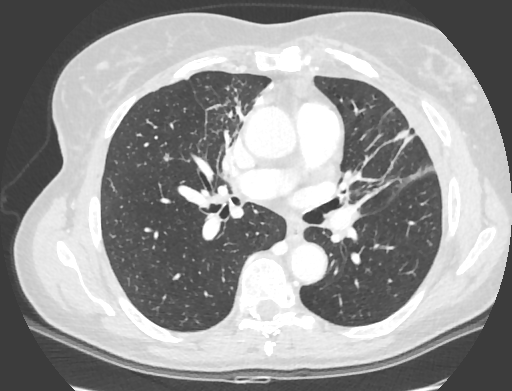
CT of the chest, contrast-enhanced, axial image at the level of the middle lung zones, lung window settings.
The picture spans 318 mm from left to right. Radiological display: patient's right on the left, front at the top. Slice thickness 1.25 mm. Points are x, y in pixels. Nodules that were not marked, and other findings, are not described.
{"findings": "There is a nodule in the right mid zone, away from the chest wall, measuring about 5 mm.", "position": "It lies at (167, 158)."}